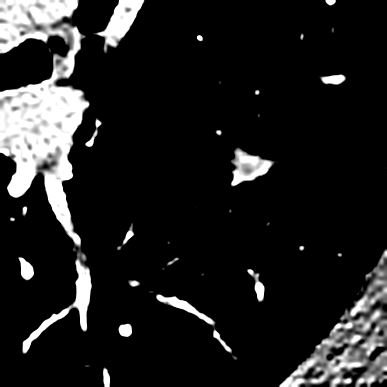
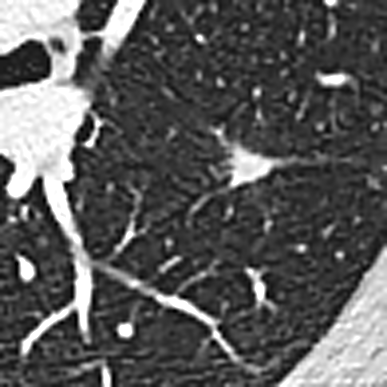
Thoracic CT, transverse slice, magnified, shown in a soft-tissue window and a lung window.
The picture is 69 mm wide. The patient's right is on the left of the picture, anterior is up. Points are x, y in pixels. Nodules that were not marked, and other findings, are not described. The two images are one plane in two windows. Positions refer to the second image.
{"findings": "This slice shows a solid nodule of about 8 mm in the lung, away from the chest wall.", "position": "(249, 168).", "impression": "8 mm solid nodule in the lung."}